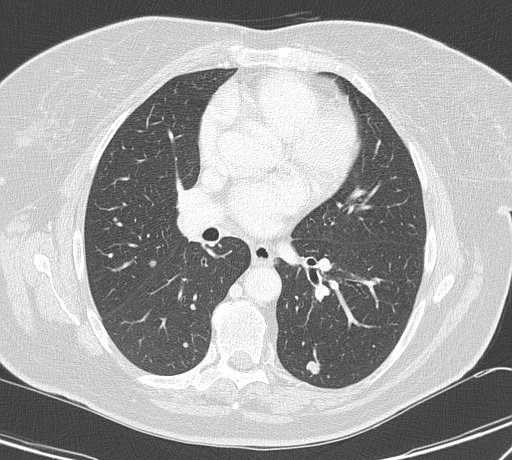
Chest CT, contrast-enhanced, six axial slices from top to bottom, lung window (level -600, width 1600 HU).
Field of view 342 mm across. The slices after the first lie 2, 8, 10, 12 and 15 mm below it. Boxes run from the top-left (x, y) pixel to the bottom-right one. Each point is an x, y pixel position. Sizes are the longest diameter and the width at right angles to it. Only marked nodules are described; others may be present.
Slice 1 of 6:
Five nodules are seen on this slice. (1) 0.4 x 0.3 cm nodule in the right mid lung, away from the chest wall, at (115, 220). (2) 0.5 x 0.4 cm nodule in the right mid zone, at (153, 263). (3) Nodule, 0.4 x 0.3 cm, in the right mid lung, posterior, away from the chest wall, at (185, 344). (4) Nodule, 0.5 x 0.4 cm, in the right mid zone, posteriorly, surrounded by aerated lung, within (190, 304) to (196, 310). (5) 1.0 x 0.8 cm solid nodule in the left lung, posteriorly, within (307, 361) to (318, 374).
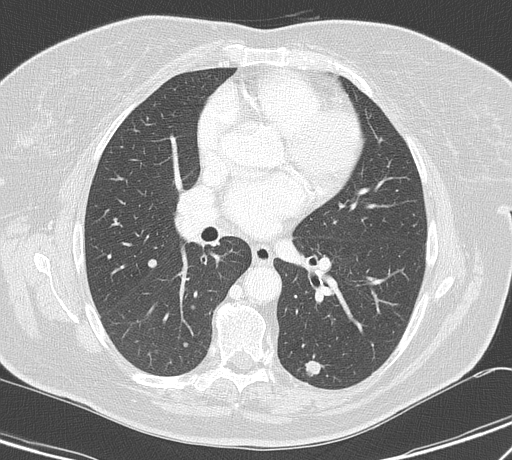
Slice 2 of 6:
There are five pulmonary nodules on this slice. (1) Nodule, 0.4 x 0.3 cm, in the right mid lung, away from the chest wall, at (116, 219). (2) Nodule, 0.7 x 0.6 cm, in the right mid lung, away from the chest wall, within (148, 258) to (157, 268). (3) 0.4 x 0.3 cm nodule in the right mid zone, posterior, away from the chest wall, at (185, 344). (4) Nodule, 0.4 x 0.3 cm, in the mid zone of the right lung, posteriorly, at (193, 307). (5) Solid nodule, 1.2 x 1.1 cm, in the left lung, posteriorly, close to the pleura, within (306, 361) to (321, 376).
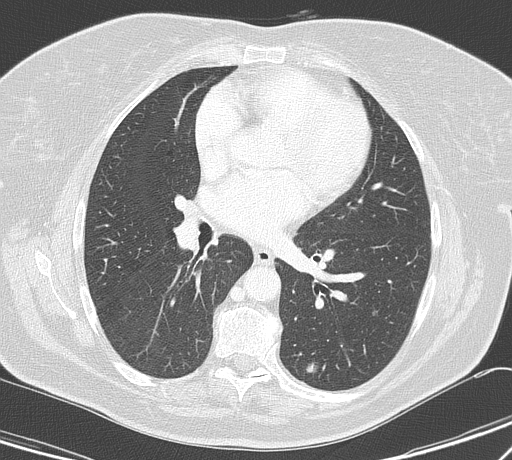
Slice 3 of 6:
There is a solid nodule in the left lung, posteriorly, measuring about 0.8 x 0.7 cm. It is larger on the slices above. It lies within (307, 363) to (318, 372).
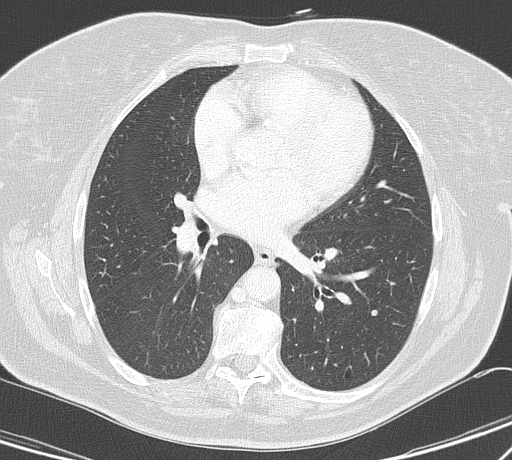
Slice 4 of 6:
A nodule is seen in the left lung, posteriorly, away from the chest wall; it measures about 0.6 x 0.5 cm on this slice. Location on the image: (370, 310) to (378, 316).
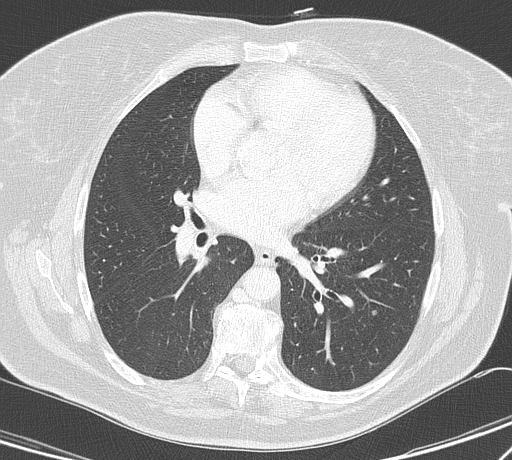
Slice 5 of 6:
This slice shows a nodule of about 0.4 x 0.4 cm in the left lung, posteriorly. Position: (374, 313).
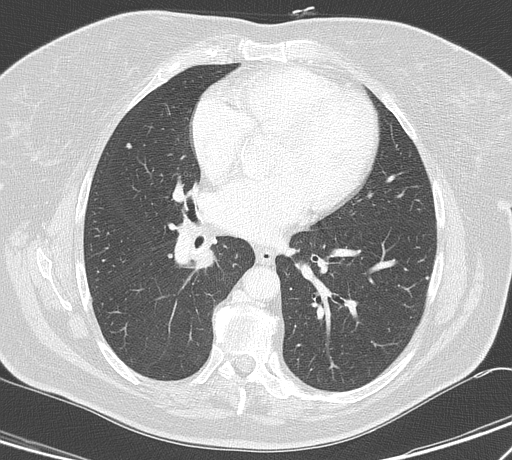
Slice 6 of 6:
Two nodules are seen on this slice. (1) 0.5 x 0.4 cm nodule in the mid zone of the right lung, anteriorly, within (126, 143) to (132, 149). (2) Nodule, 0.4 x 0.4 cm, in the right mid zone, against the mediastinum or hilum, at (170, 256).
Summary: Multiple pulmonary nodules in both lungs.